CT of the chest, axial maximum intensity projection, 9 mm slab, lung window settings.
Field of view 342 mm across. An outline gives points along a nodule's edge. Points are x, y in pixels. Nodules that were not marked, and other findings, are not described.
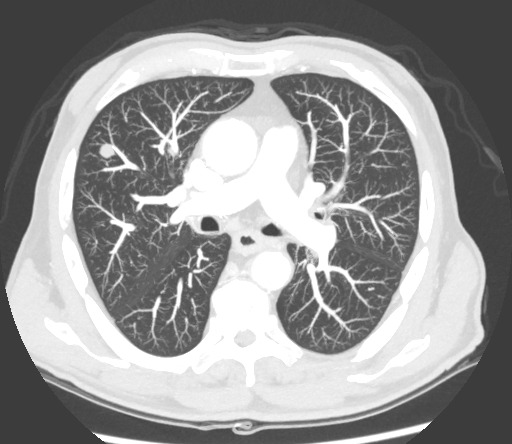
Findings: This projection shows a solid nodule of about 1.2 x 1.1 cm in the right mid zone, anterior. Its edge follows 105,141 105,143 101,146 99,153 104,158 109,158 114,155 115,152 112,145 108,144.
IMPRESSION: Right mid zone: solid nodule, 1.2 cm.